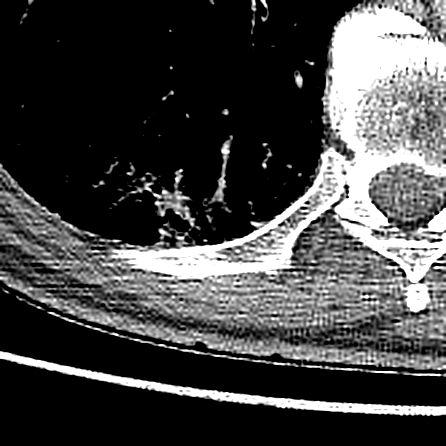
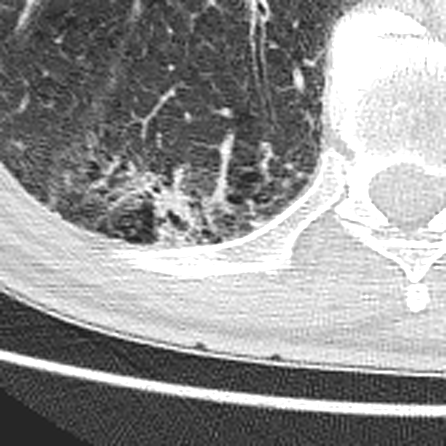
Chest CT, axial image, magnified, mediastinal window, then lung window.
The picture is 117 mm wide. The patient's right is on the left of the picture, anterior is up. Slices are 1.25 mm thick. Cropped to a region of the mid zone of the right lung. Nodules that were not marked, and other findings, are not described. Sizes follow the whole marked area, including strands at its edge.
FINDINGS: Solid pulmonary nodule in the right mid zone, against the costal pleura, about 27 by 17 mm.
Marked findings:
27 mm solid pulmonary nodule in the mid zone of the right lung.